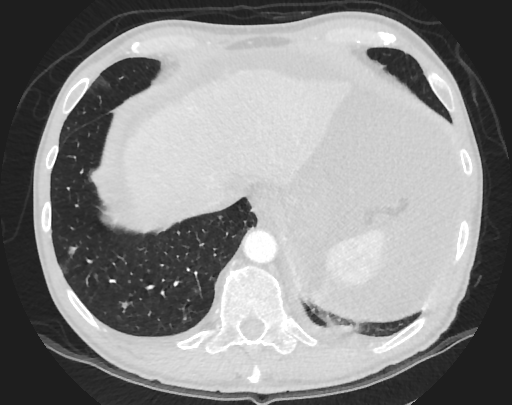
Thoracic CT, contrast-enhanced, axial image, lung window (level -450, width 1500 HU).
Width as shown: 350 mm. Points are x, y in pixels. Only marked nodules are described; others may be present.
FINDINGS: There are two pulmonary nodules on this slice. (1) Nodule, 0.6 x 0.6 cm, in the lower zone of the right lung, subpleural, at (72, 251). (2) 0.6 x 0.5 cm nodule in the lower zone of the right lung, posteriorly, at (125, 305).
IMPRESSION: Two pulmonary nodules in the right lung, the largest 0.6 cm on this slice.